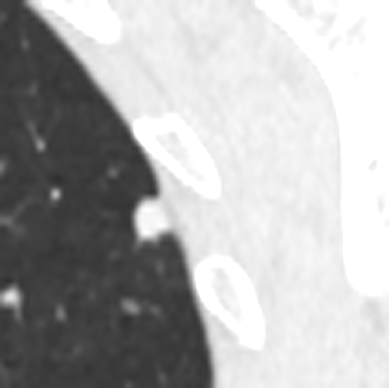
CT of the chest, coronal reformat, magnified, lung window.
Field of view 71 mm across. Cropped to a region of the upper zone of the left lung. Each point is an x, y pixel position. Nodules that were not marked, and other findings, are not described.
Description: A rounded solid lung nodule is seen in the upper zone of the left lung; it measures about 0.7 x 0.6 cm on this plane. Position: (152, 217).